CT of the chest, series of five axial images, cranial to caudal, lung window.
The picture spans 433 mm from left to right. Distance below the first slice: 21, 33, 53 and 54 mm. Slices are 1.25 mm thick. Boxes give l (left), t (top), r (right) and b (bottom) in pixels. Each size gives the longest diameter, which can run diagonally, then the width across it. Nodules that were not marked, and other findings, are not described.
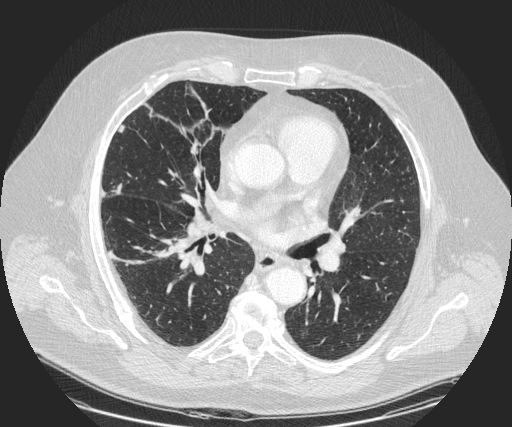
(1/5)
A solid nodule is seen in the mid zone of the right lung, anteriorly; it measures about 8 x 5 mm on this slice. It is of uniform soft-tissue density and hides the vessels within it. Location on the image: l=118, t=125, r=125, b=132.
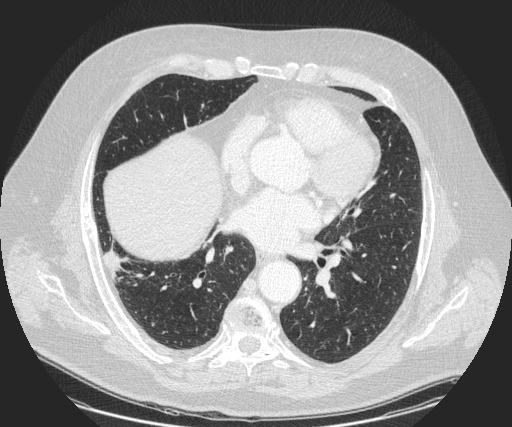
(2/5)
There is a solid nodule in the right lower lobe, abutting the pleura, measuring about 21 x 14 mm. It lies within l=104, t=252, r=120, b=276.
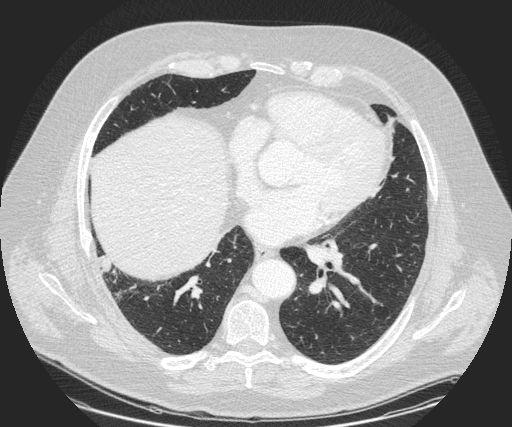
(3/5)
This slice shows a solid nodule of about 11 x 8 mm in the right lower lobe. It is larger on the slices above. Location on the image: l=103, t=257, r=109, b=269.
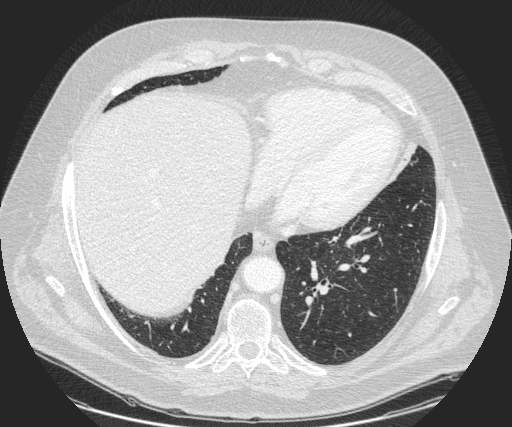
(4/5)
No nodule is recorded at this level.
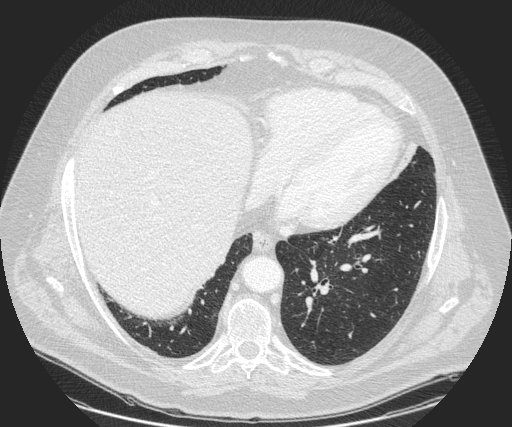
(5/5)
No nodule is marked on this slice.
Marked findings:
Two nodules are seen on these slices in the right lung.